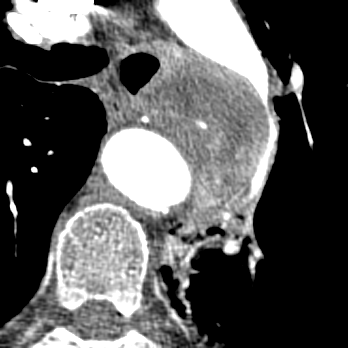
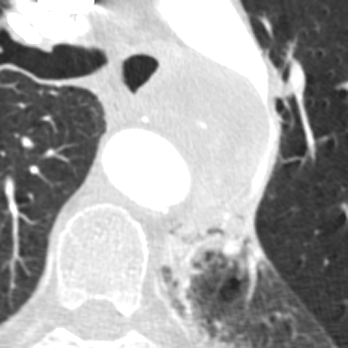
Chest CT, several views of one mass.
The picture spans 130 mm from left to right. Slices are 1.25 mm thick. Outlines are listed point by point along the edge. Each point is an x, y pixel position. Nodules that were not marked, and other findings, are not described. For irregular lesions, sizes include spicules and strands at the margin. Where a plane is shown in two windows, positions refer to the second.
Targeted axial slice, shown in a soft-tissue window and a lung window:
There is a solid mass in the lung, abutting the mediastinal or hilar structures, measuring about 70 by 44 mm. It is of uniform soft-tissue density and hides the vessels within it. On the soft-tissue window it remains visible, about 60 HU. Its edge follows 167,43 162,71 147,94 145,111 156,130 194,146 201,177 185,226 208,227 251,194 266,145 266,117 240,74.
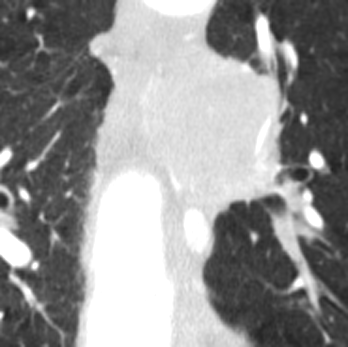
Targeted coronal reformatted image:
At this level it is about 53 by 46 mm. Its outline runs through 168,83 164,93 155,98 148,110 149,118 162,132 161,152 153,161 164,162 176,175 252,175 254,139 266,121 273,95 271,83.
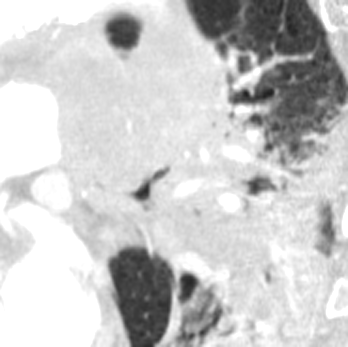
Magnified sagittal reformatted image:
The mass measures about 67 by 42 mm here. Its outline runs through 50,83 66,105 57,126 65,140 66,164 86,175 147,175 166,161 159,142 168,130 178,127 171,117 225,115 218,109 217,87 209,83.
Summary: Solid mass in the lung. It measures 70 by 44 mm on its widest slice and 35 mm from top to bottom, volume about 48 mL.